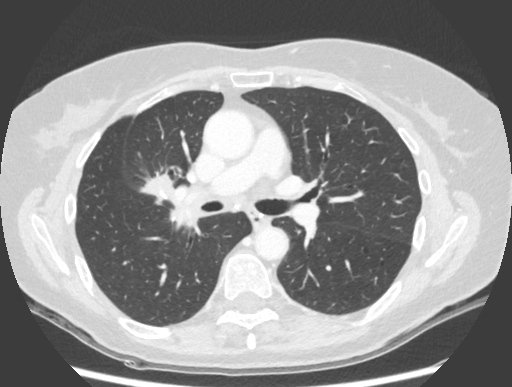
Chest CT with intravenous contrast, four axial slices from top to bottom, lung window.
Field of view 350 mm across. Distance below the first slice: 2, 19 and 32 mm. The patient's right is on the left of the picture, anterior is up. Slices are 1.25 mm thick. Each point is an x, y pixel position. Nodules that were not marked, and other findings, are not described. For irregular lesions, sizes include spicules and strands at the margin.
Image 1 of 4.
Lobulated or irregular solid mass in the mid zone of the right lung, against the mediastinum or hilum, about 4.1 x 2.3 cm. It is of uniform soft-tissue density and hides the vessels within it. Position: (164, 183).
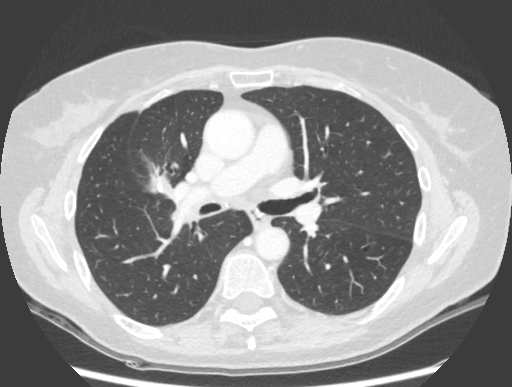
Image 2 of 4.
There is a solid nodule in the right mid zone, measuring about 2.7 x 1.6 cm. It lies at (154, 179).
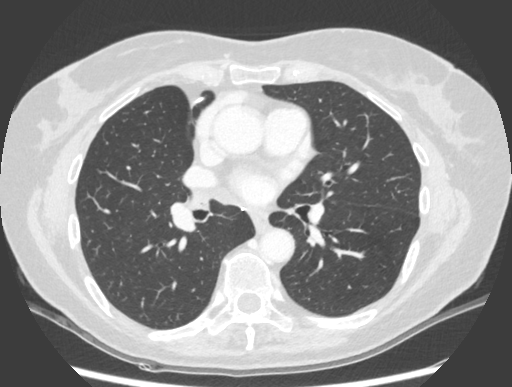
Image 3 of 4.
No marked nodule on this slice.
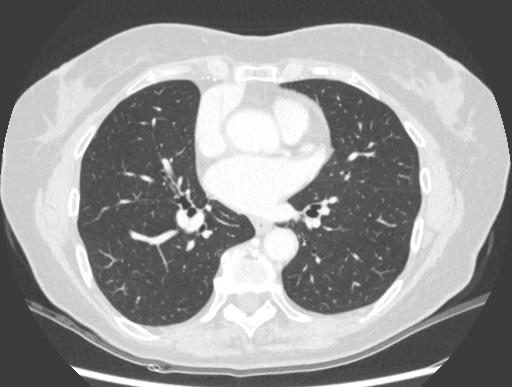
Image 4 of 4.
No nodule is recorded at this level.
Summary: Solid mass in the right mid lung, up to 4.1 cm on these images.